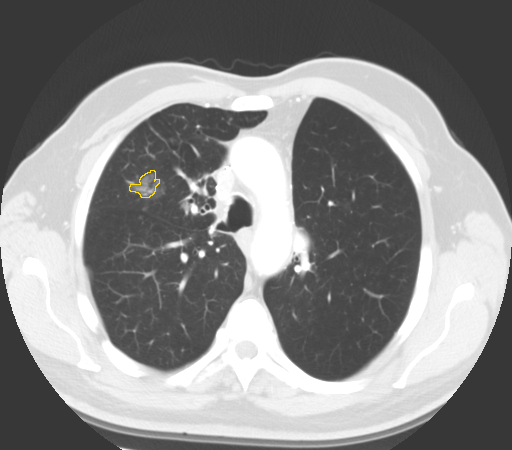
CT of the chest with intravenous contrast, axial image, lung window settings.
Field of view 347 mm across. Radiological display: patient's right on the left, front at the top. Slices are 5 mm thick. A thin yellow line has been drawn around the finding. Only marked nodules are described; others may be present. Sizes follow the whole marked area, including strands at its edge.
This slice shows an irregularly shaped pulmonary nodule of about 20 x 14 mm in the right lung, away from the chest wall.